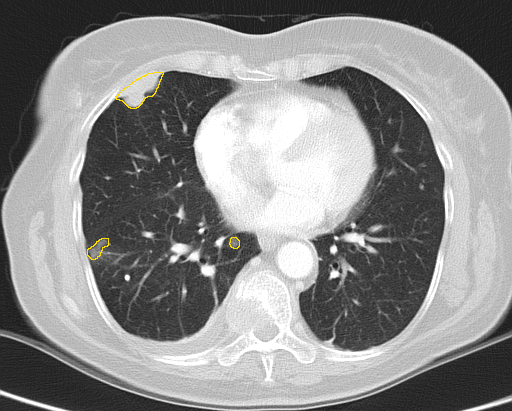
Thoracic CT, axial image, lung window settings.
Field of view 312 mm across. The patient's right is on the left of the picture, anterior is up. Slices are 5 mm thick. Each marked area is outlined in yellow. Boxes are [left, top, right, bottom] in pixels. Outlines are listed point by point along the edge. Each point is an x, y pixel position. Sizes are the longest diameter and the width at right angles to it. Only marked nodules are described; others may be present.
Findings: This slice shows three pulmonary lesions. (1) Pulmonary nodule, 15 by 7 mm, in the right lung, abutting the pleura, outline 107,239 102,239 88,250 88,254 92,258 96,257 99,254 101,247 107,244. (2) 32 by 14 mm solid lesion in the right lung, anteriorly, outline 162,73 148,74 122,91 117,98 122,99 131,107 137,106 145,96 151,95 154,92. (3) 6 mm pulmonary nodule in the lower zone of the right lung, within [230, 238, 238, 247].
Conclusion: Three pulmonary lesions in the right lung, the largest 32 mm on this slice.